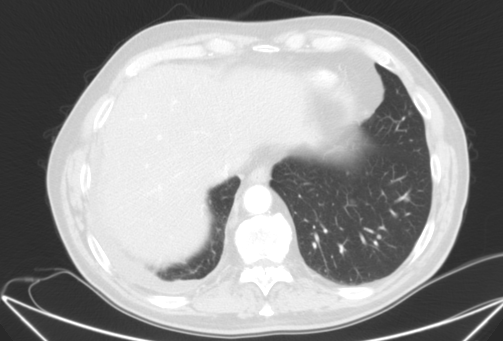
CT of the chest, contrast-enhanced, transverse slice, lung window (level -550, width 1400 HU).
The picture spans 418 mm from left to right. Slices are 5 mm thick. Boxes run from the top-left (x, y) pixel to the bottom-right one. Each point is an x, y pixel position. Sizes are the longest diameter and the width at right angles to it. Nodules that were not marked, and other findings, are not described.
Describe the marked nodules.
There are two pulmonary nodules on this slice. (1) Nodule, 5 mm, in the left lower zone, posterior, surrounded by aerated lung, at (379, 236). (2) Nodule, 6 by 4 mm, in the lower zone of the left lung, within (404, 197) to (410, 201).